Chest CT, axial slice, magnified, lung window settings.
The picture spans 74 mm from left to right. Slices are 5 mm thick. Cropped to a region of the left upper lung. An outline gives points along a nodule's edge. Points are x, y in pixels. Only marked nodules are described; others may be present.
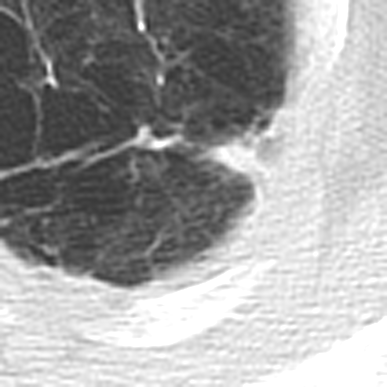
- Findings: This slice shows a solid nodule of about 1.0 x 0.5 cm in the left upper zone.
- Position: (216, 151) (218, 167) (242, 174) (257, 174) (262, 168) (262, 159) (253, 150) (225, 146).